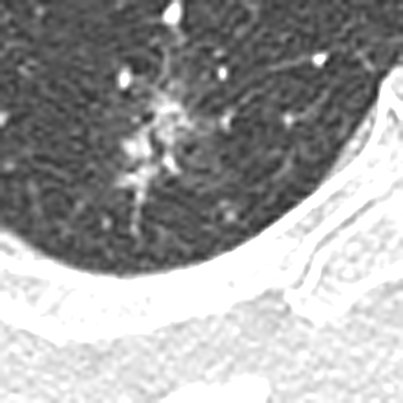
Thoracic CT, axial image, magnified, lung window.
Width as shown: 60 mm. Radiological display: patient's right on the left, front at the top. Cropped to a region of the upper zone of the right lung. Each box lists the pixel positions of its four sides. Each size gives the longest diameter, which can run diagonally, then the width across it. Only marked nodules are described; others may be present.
{"findings": "Subsolid pulmonary nodule in the right upper lung, about 1.0 x 0.8 cm.", "position": "Its bounding box is left=150, top=98, right=210, bottom=158."}